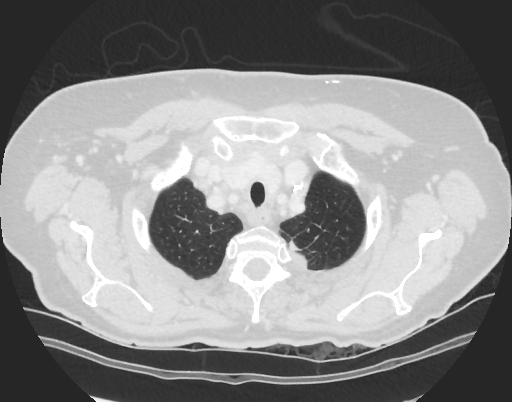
Chest CT, contrast-enhanced, series of five axial images, cranial to caudal, lung window settings.
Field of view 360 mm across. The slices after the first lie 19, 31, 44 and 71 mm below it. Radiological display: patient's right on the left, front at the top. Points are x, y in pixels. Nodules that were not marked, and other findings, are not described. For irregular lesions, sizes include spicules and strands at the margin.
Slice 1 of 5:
This slice shows a solid mass of about 23 by 8 mm in the upper zone of the left lung, posteriorly. This slice passes near its upper edge. Position: (302, 263).
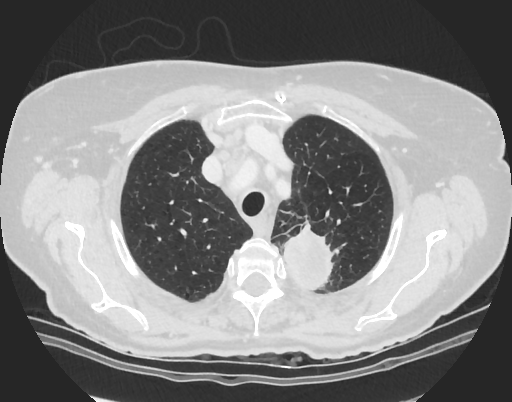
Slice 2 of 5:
It measures about 47 by 34 mm on this slice. Location on the image: (308, 259).
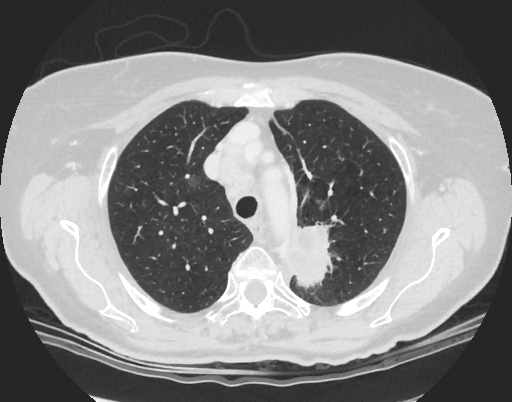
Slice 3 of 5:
The mass measures about 47 by 35 mm here. It is dense throughout, with no ground-glass part. Position: (308, 257).
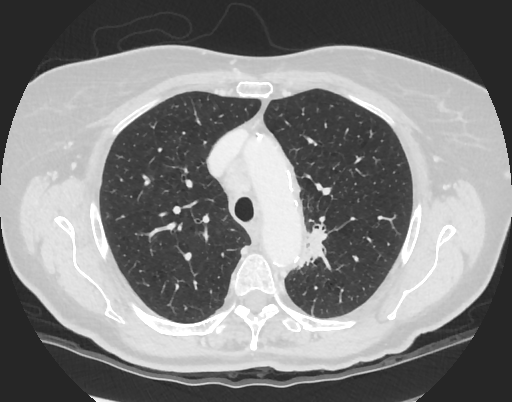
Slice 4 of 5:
About 31 by 14 mm here. It is larger on the slices above. Location on the image: (315, 249).
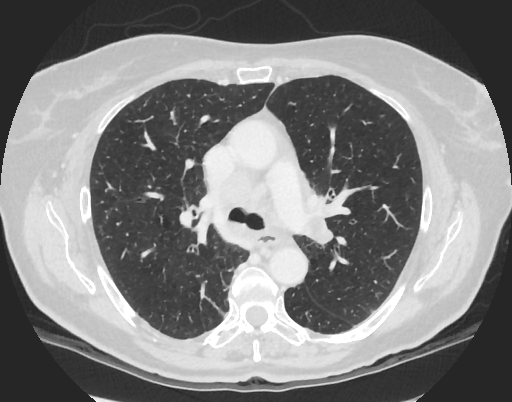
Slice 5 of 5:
No nodule is recorded at this level.
IMPRESSION: Solid mass in the upper zone of the left lung. It measures 47 by 34 mm on its widest slice and 51 mm from top to bottom, volume about 35 mL.